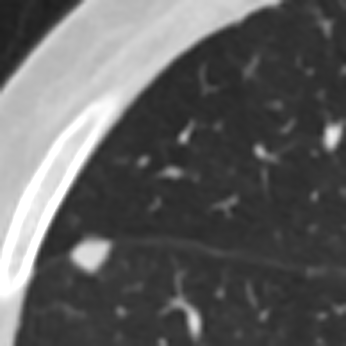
CT of the chest, series of four magnified axial images, cranial to caudal, lung window (level -450, width 1500 HU).
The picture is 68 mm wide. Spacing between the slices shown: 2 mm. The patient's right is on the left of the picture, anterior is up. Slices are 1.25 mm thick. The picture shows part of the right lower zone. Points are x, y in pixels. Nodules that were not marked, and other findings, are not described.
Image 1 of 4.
Solid lung nodule in the right lower lung, about 6 mm. This slice passes near its upper edge. Location on the image: (91, 256).
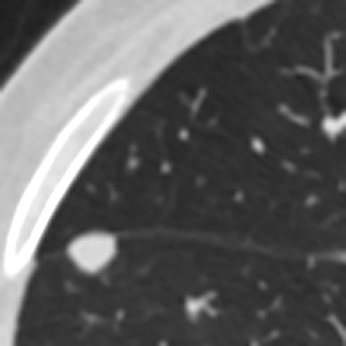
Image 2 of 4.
There is a solid lung nodule in the lower zone of the right lung, peripheral, measuring about 8 mm. Position: (94, 253).
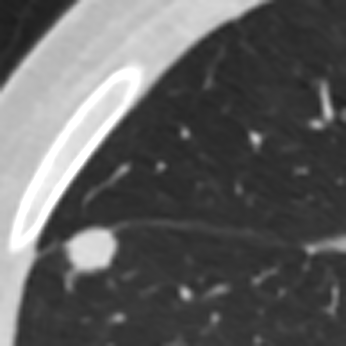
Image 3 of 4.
A solid lung nodule is seen in the right lower zone, close to the pleura; it measures about 10 x 8 mm on this slice. It is of uniform soft-tissue density and hides the vessels within it. Position: (93, 253).
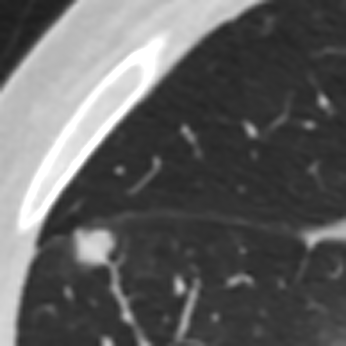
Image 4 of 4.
Solid lung nodule in the right lower zone, peripheral, about 8 mm. Position: (96, 249).
IMPRESSION: Solid lung nodule in the lower zone of the right lung. It measures 10 x 8 mm on its widest slice and 9 mm from top to bottom, volume about 300 mm³.